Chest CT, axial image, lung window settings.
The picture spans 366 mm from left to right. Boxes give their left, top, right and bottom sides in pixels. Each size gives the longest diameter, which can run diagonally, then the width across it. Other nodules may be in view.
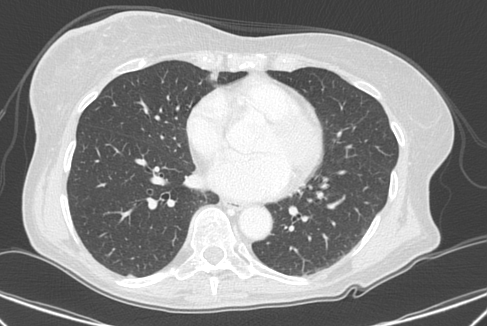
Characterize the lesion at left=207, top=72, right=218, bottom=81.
Solid nodule in the right lung, anterior, about 10 by 8 mm.